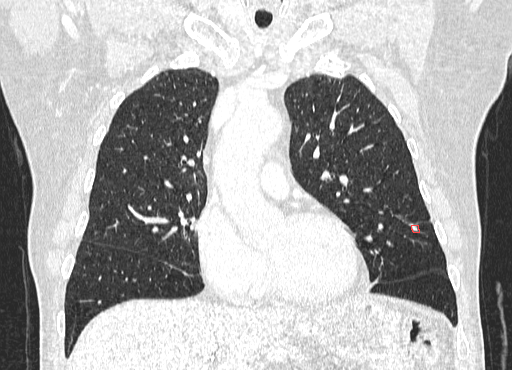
CT of the chest with intravenous contrast, coronal reformat, lung window settings.
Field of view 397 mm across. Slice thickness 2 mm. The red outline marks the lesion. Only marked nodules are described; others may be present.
There is a solid nodule in the left lung, measuring about 0.6 x 0.4 cm.